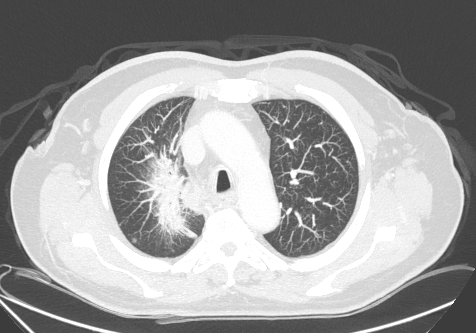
Chest CT, contrast-enhanced, axial MIP over 11 mm, lung window settings.
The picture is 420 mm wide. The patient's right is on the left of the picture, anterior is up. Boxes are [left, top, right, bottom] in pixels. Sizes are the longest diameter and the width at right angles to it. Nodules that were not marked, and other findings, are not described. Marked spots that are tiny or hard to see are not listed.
- Findings: A solid mass is seen in the right upper zone; it measures about 30 x 18 mm on this projection.
- Position: [182, 184, 204, 213].